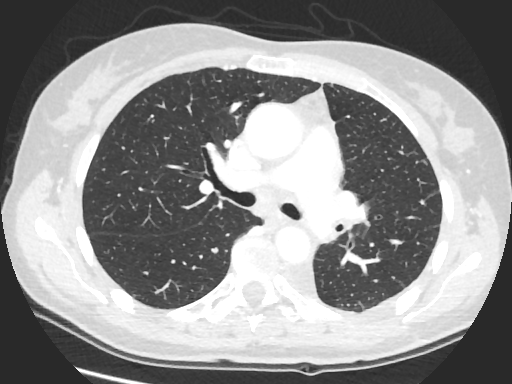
Chest CT with intravenous contrast, transverse slice, lung window (level -550, width 1400 HU).
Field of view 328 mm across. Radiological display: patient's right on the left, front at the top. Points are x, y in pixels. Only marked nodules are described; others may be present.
Nodule in the mid zone of the right lung, posterior, about 4 mm. Location on the image: (215, 250).